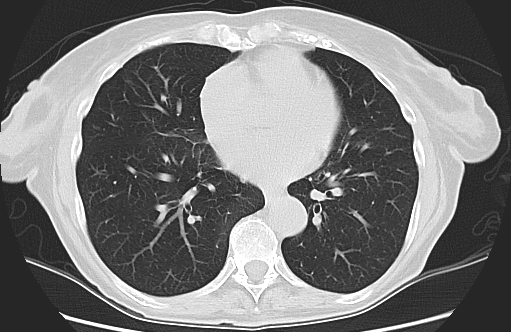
Thoracic CT, series of six axial images, cranial to caudal, lung window settings.
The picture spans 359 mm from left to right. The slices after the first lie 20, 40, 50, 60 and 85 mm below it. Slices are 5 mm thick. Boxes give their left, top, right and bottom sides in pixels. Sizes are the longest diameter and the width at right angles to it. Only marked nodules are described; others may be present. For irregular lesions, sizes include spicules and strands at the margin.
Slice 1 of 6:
No nodule is recorded at this level.
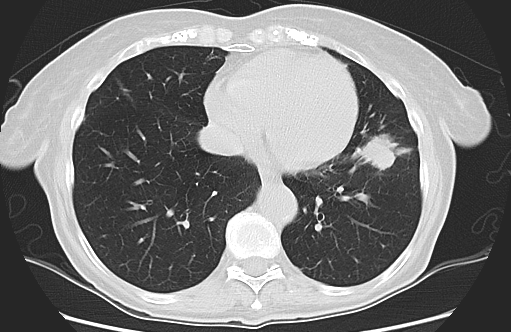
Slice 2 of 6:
This slice shows a solid mass of about 39 by 26 mm in the left lung, close to the pleura. Its bounding box is left=355, top=132, right=410, bottom=168.
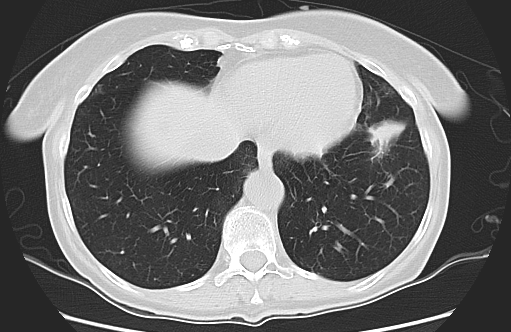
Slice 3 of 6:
About 37 by 21 mm here. Its bounding box is left=370, top=119, right=405, bottom=165.
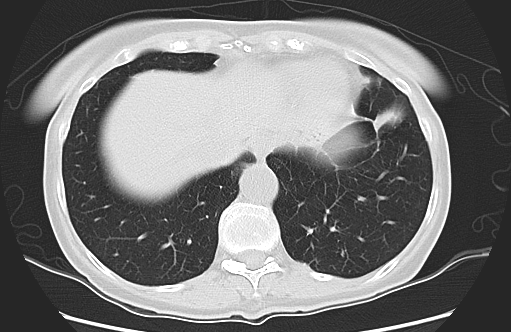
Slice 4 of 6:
The mass measures about 26 by 14 mm here. Position: left=370, top=109, right=403, bottom=132.
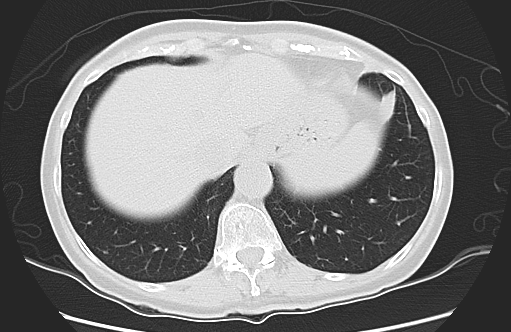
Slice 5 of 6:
The mass measures about 26 by 9 mm here. It lies within left=382, top=89, right=395, bottom=123.
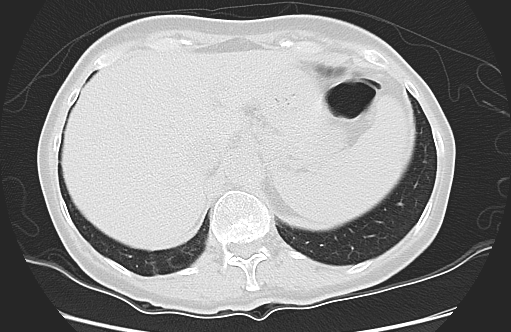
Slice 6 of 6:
No nodule is recorded at this level.
Impression: Solid mass in the left lung, up to 39 mm on these images. A lung mass over 3 cm is treated as cancer until proven otherwise and usually needs PET/CT and tissue sampling.